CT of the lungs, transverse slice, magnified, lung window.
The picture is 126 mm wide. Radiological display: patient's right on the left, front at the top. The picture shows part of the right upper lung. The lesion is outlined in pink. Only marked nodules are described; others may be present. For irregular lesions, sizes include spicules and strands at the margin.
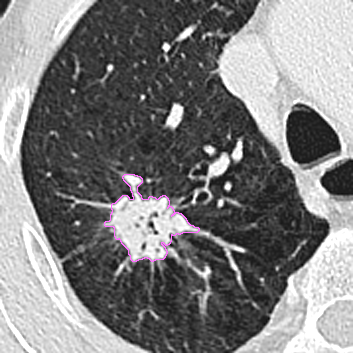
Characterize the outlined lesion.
Solid pulmonary nodule in the right upper zone, surrounded by aerated lung, about 33 by 30 mm.